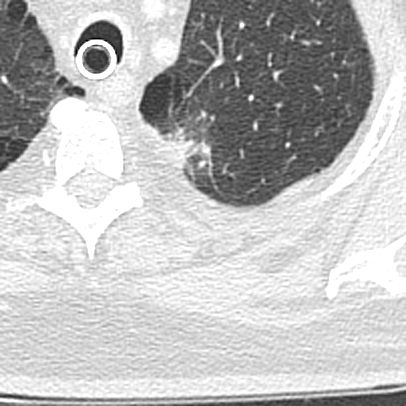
CT of the chest, targeted transverse slice, lung window (level -600, width 1500 HU).
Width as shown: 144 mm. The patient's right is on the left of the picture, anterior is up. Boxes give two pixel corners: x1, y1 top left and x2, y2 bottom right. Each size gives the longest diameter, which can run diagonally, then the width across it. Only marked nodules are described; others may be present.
Description: Solid nodule in the lung, about 19 by 13 mm. Its bounding box is x1=163 y1=127 x2=212 y2=165.